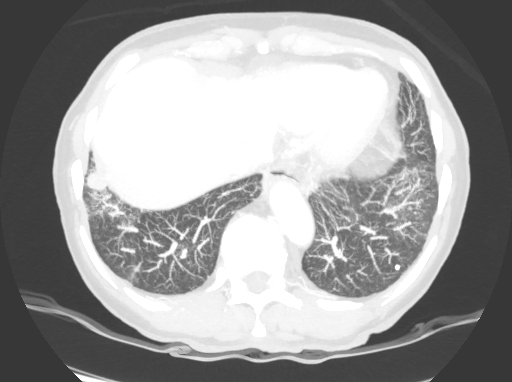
Chest CT, contrast-enhanced, axial maximum intensity projection, 11 mm slab, lung window (level -600, width 1500 HU).
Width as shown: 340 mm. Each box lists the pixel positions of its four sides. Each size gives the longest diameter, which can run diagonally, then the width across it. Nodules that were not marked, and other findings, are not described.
FINDINGS: A solid nodule is seen in the right lower lung; it measures about 1.6 x 1.4 cm on this projection. It lies within left=87, top=170, right=109, bottom=192.
Summary: Right lower zone: solid nodule, 1.6 cm.